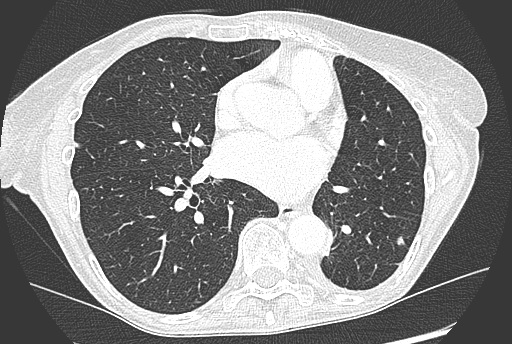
CT of the chest with intravenous contrast, an overview slice, then enlarged views.
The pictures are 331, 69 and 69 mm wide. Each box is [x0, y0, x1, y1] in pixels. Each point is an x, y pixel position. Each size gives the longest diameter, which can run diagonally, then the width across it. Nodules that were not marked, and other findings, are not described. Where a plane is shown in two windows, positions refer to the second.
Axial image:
There are two pulmonary nodules on this slice. (1) 0.6 x 0.3 cm nodule in the right lung, in contact with the chest wall pleura, at (76, 144). (2) Nodule, 0.6 x 0.5 cm, in the left lung, posteriorly, close to the pleura, within [397, 236, 404, 244].
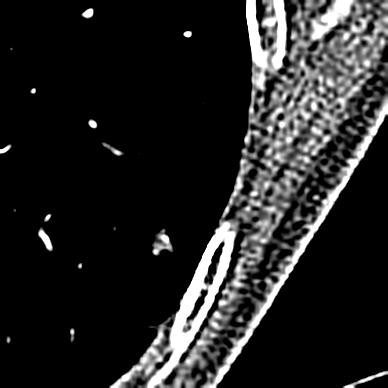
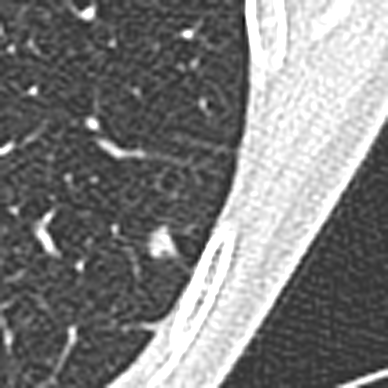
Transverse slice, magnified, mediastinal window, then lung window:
There is a nodule in the lung, close to the pleura, measuring about 0.6 x 0.5 cm. Its bounding box is [149, 225, 176, 256].
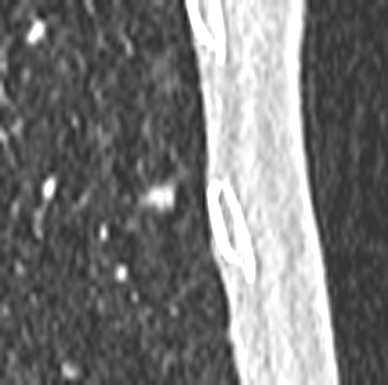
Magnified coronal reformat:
A nodule is seen in the lung; it measures about 0.6 x 0.6 cm on this plane. It lies within [149, 182, 178, 209].
Conclusion: These slices show multiple nodules in both lungs.